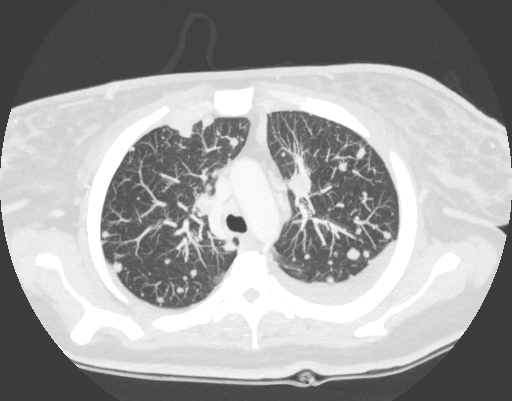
Chest CT, contrast-enhanced, axial maximum intensity projection, 10 mm slab, lung window settings.
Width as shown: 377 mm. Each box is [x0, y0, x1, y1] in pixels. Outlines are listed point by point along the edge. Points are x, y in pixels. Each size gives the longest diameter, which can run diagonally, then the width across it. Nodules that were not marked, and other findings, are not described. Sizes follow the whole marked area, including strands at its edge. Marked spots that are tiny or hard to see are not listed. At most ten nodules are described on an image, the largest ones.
{"findings": "This projection shows many lesions. (1) Irregular nodule or cluster of touching nodules, 1.4 x 0.7 cm, in the right lung, within [98, 231, 110, 249]. (2) Cluster of touching nodules or irregular nodule, 1.6 x 0.9 cm, in the right upper zone, posteriorly, within [110, 255, 123, 274]. (3) 3.7 x 1.9 cm group of merging nodules or irregular mass in the right upper lobe, anteriorly, outline 214,117 213,114 185,114 171,119 165,126 175,130 182,138 187,139 192,136 194,126 200,121 202,122 203,130 212,127 211,124. (4) Nodule, 1.2 x 0.8 cm, in the upper zone of the right lung, anterior, outline 224,138 233,147 236,147 238,145 237,138 235,137. (5) 3.3 x 1.9 cm solid mass in the left upper lobe, outline 302,156 296,160 300,172 298,173 295,171 287,183 289,190 296,200 305,199 312,188 312,180 304,166 304,157. (6) Nodule, 1.0 x 0.8 cm, in the left upper lung, within [333, 225, 345, 236]. (7) Nodule, 0.9 x 0.7 cm, in the left lung, within [338, 161, 348, 171]. (8) Nodule, 1.2 x 1.1 cm, in the left upper lung, posterior, outline 349,248 346,255 348,260 351,259 355,261 359,259 361,256 361,251 357,248. (9) Nodule, 1.1 x 0.7 cm, in the left upper lung, anteriorly, within [357, 146, 366, 160]. (10) 1.2 x 0.7 cm cluster of touching nodules or irregular nodule in the upper zone of the left lung, posterior, within [362, 250, 372, 265].", "impression": "Multiple pulmonary lesions in both lungs, up to 3.7 cm here."}